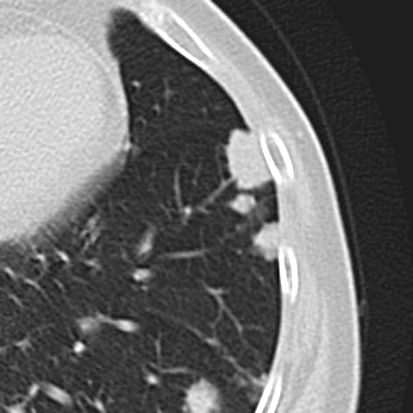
Chest CT, targeted transverse slice, lung window (level -450, width 1500 HU).
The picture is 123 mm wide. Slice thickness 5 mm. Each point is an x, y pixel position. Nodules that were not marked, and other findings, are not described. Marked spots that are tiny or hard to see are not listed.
Findings: This slice shows at least three nodules. (1) 0.8 x 0.6 cm solid nodule, at (245, 205). (2) Solid nodule, 2.0 x 1.3 cm, at (247, 161). (3) 1.3 x 0.7 cm solid nodule, at (267, 240).
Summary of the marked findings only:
Multiple pulmonary nodules, up to 2.0 cm here.